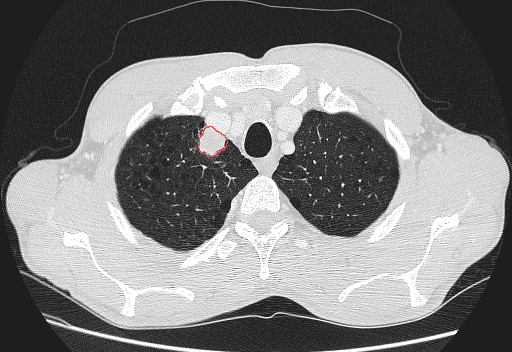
CT of the lungs, axial slice, lung window.
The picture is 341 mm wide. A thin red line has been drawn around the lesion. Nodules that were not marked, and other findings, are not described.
- Findings: Solid nodule in the right upper lobe, anterior, against the mediastinum or hilum, about 1.9 x 1.9 cm.